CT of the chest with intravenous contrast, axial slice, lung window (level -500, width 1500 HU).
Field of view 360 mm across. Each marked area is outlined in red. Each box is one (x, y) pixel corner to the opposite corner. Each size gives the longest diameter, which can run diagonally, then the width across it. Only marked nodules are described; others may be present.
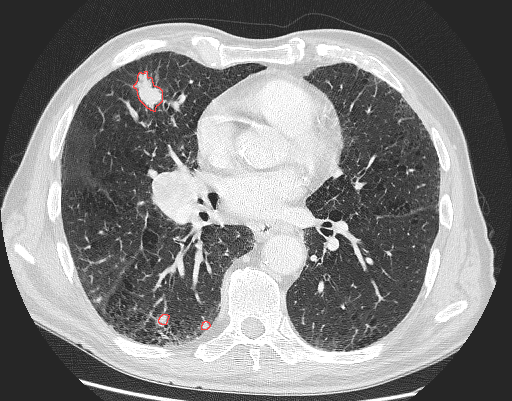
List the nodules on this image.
There are three pulmonary nodules on this slice. (1) 2.8 x 1.7 cm solid lung mass in the right lung, anteriorly, within (134, 72) to (161, 110). (2) Solid pulmonary nodule, 0.7 x 0.5 cm, in the right mid lung, posterior, within (159, 315) to (168, 323). (3) 0.6 x 0.4 cm pulmonary nodule in the right lung, posteriorly, within (202, 322) to (209, 328).